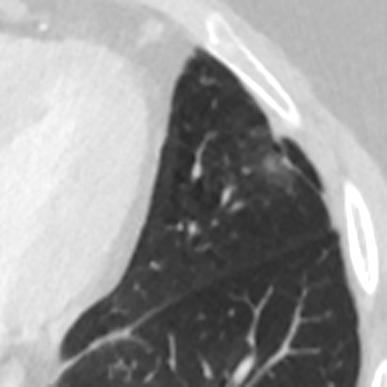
Chest CT, series of six enlarged axial images, cranial to caudal, lung window.
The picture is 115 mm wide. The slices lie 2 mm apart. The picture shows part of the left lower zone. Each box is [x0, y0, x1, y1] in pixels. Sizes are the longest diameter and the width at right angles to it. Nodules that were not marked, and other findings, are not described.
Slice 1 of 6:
Solid nodule in the left lower lung, about 5 mm. It is larger on the slices below. Position: [265, 156, 280, 172].
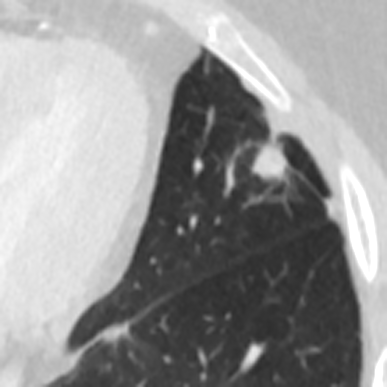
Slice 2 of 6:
There is a solid nodule in the left lower zone, measuring about 12 x 11 mm. Its bounding box is [251, 145, 289, 180].
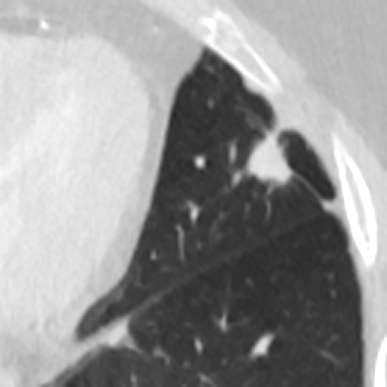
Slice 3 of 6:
This slice shows a solid nodule of about 17 x 14 mm in the left lower lung. It is of uniform soft-tissue density and hides the vessels within it. Position: [248, 129, 294, 183].
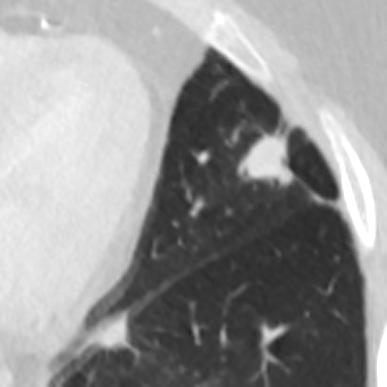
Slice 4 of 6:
Solid nodule in the lower zone of the left lung, about 18 x 16 mm. Location on the image: [242, 135, 294, 188].
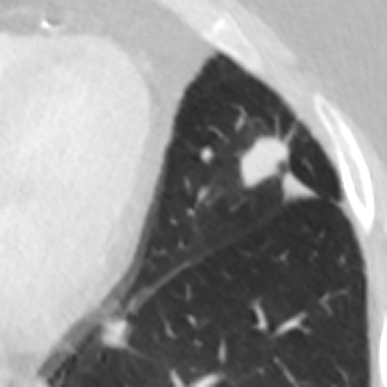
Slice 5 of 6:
This slice shows a solid nodule of about 16 x 12 mm in the left lower zone. Its bounding box is [242, 139, 289, 186].
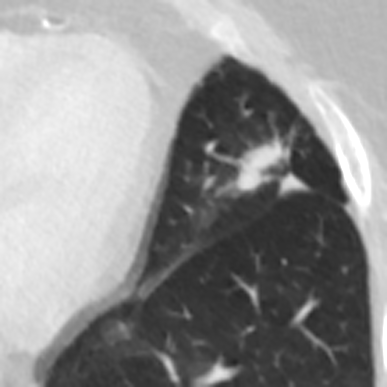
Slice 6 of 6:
This slice shows a solid nodule of about 19 x 11 mm in the lower zone of the left lung. Position: [237, 139, 291, 191].
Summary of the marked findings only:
Solid nodule in the lower zone of the left lung. It measures 18 x 16 mm on its widest slice and 12 mm from top to bottom, volume about 1.5 mL.